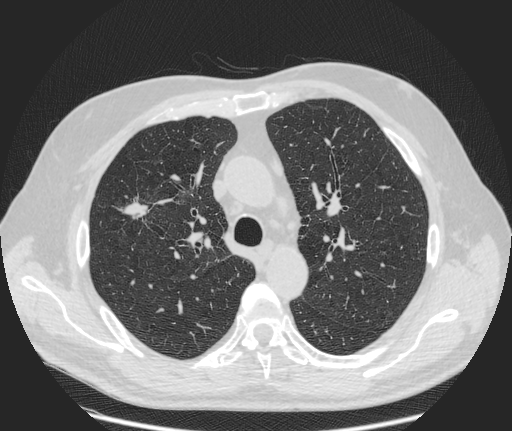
Chest CT, axial image, lung window (level -500, width 1500 HU).
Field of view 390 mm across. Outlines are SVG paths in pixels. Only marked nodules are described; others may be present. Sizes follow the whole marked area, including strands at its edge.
{"findings": "There is a solid nodule in the right upper lobe, measuring about 1.9 x 1.0 cm.", "position": "Its edge follows M147 205L140 206L138 203L133 204L129 207L127 206L124 212L133 213L134 215H138L141 213L147 212L145 210Z."}